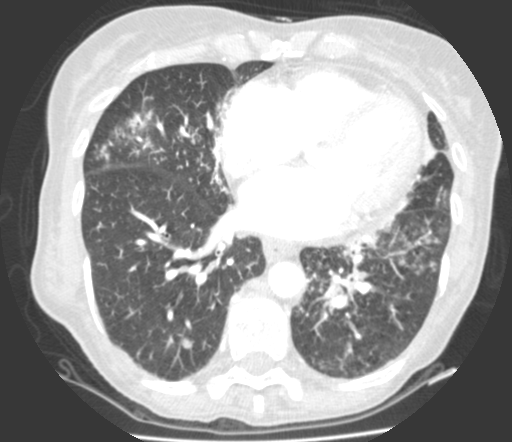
CT of the lungs, axial slice, lung window settings.
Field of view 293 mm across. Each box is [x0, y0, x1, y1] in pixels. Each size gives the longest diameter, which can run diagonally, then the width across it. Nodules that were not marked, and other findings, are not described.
Findings: This slice shows a solid nodule of about 7 mm in the right lung, posteriorly. It lies within [182, 338, 192, 349].